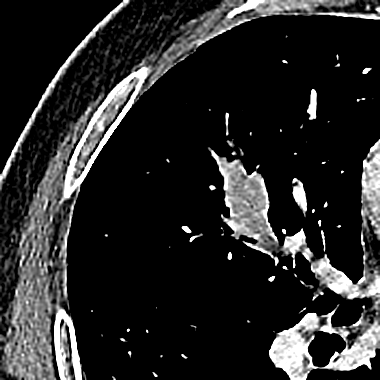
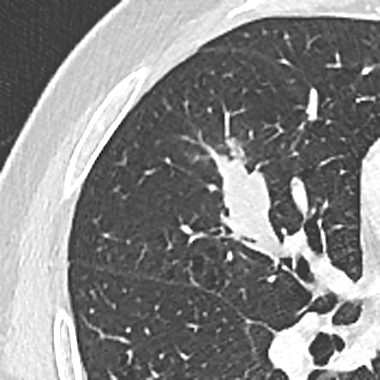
Thoracic CT, one mass in several planes.
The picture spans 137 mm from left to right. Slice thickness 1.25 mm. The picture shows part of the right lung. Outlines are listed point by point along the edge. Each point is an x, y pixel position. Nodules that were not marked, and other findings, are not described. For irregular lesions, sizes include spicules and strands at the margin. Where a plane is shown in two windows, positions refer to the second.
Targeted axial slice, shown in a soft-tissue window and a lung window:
There is a solid mass in the right lung, measuring about 49 x 20 mm. It is dense throughout, with no ground-glass part. On the soft-tissue window it remains visible, about 80 HU. Its edge follows 232,136 227,142 234,159 216,154 223,221 240,241 254,242 252,248 276,261 286,259 289,251 268,217 265,177 244,169 248,156.
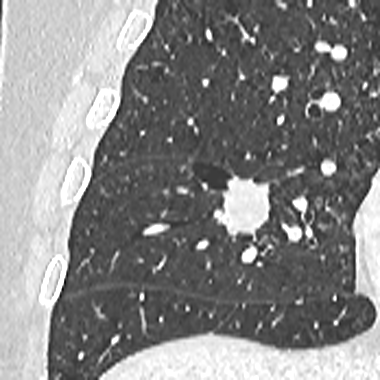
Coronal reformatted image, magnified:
About 22 x 20 mm here. Its edge follows 235,176 226,181 222,217 231,222 234,230 242,234 253,234 269,219 270,186 268,183 242,180.
Impression: Solid mass in the right lung. It has a volume of about 6.5 mL and a craniocaudal extent of 21 mm.